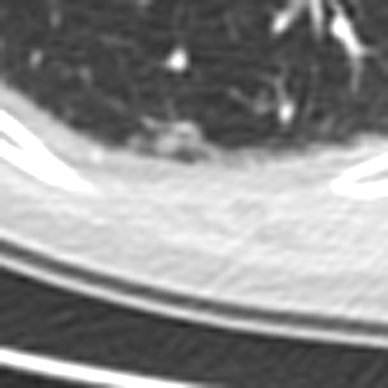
Thoracic CT, six enlarged axial slices from top to bottom, lung window (level -550, width 1400 HU).
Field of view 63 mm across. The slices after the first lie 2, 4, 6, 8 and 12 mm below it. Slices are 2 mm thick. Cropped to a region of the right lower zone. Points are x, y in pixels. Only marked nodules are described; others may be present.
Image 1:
Solid lung nodule in the right lower lung, about 8 by 4 mm. This slice passes near its upper edge. It lies at (177, 137).
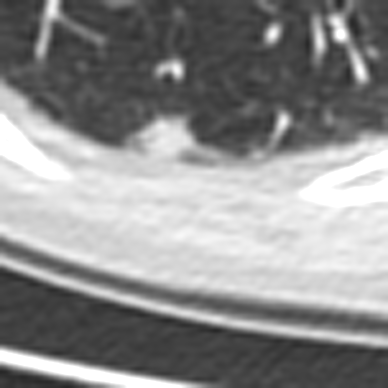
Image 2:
This slice shows a solid lung nodule of about 9 by 7 mm in the right lower zone. Position: (168, 141).
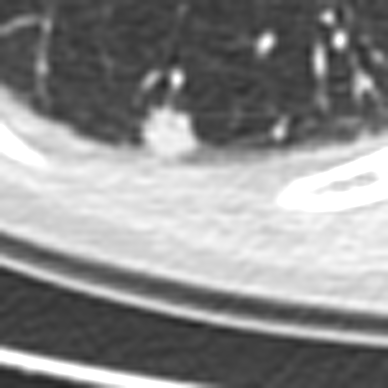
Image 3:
This slice shows a solid lung nodule of about 10 by 9 mm in the right lower lung, abutting the pleura. It lies at (170, 137).
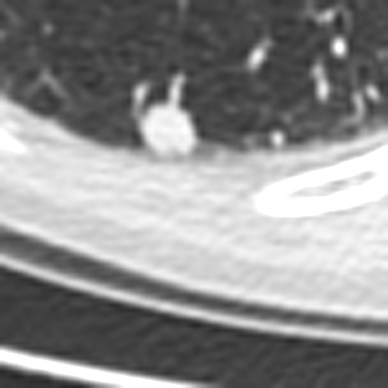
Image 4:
A solid lung nodule is seen in the right lower zone, in contact with the chest wall pleura; it measures about 11 by 9 mm on this slice. It is dense throughout, with no ground-glass part.
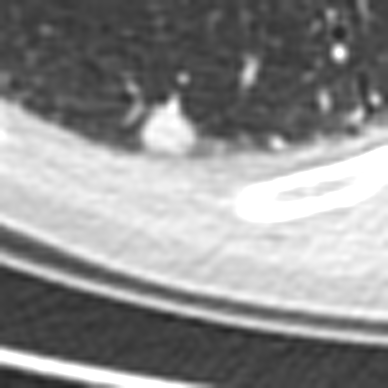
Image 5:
There is a solid lung nodule in the right lower lung, in contact with the chest wall pleura, measuring about 10 by 8 mm. It lies at (174, 134).
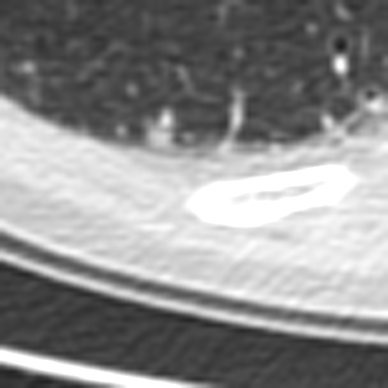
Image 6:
Solid lung nodule in the lower zone of the right lung, about 5 mm. This slice passes near its lower edge. Position: (159, 142).
Summary: Solid lung nodule in the lower zone of the right lung. It has a volume of about 640 mm³ and a craniocaudal extent of 13 mm.